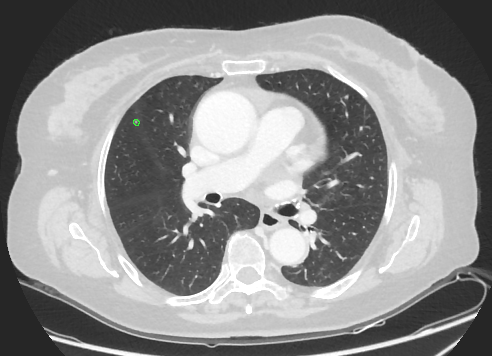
Chest CT with intravenous contrast, axial image, lung window (level -500, width 1500 HU).
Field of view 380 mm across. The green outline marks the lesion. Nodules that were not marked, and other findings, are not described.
FINDINGS: There is a lung nodule in the right mid zone, anterior, subpleural, measuring about 4 mm. Distance to the pleura is about 9 mm.
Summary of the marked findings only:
4 mm lung nodule in the right mid lung.